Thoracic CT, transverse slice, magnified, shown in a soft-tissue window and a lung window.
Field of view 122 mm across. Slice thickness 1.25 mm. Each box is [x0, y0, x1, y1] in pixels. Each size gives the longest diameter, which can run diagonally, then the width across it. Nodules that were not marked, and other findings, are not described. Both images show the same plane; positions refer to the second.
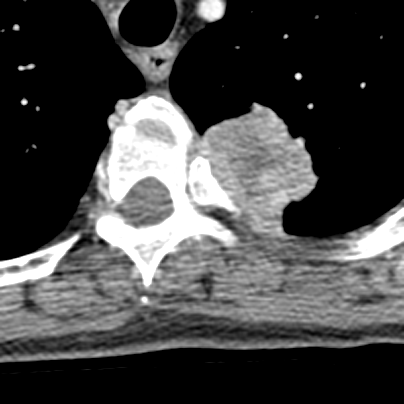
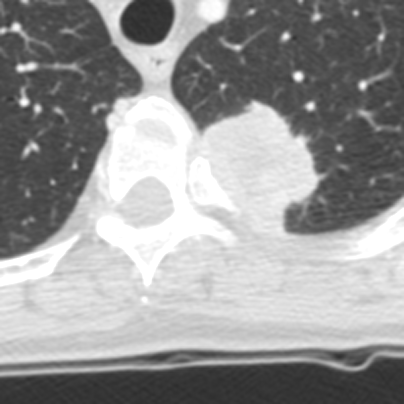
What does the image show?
A solid mass is seen in the lung; it measures about 40 by 32 mm on this slice.
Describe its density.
It is dense throughout, with no ground-glass part. It is of soft-tissue attenuation, about 90 HU.
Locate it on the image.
Position: [205, 101, 319, 230].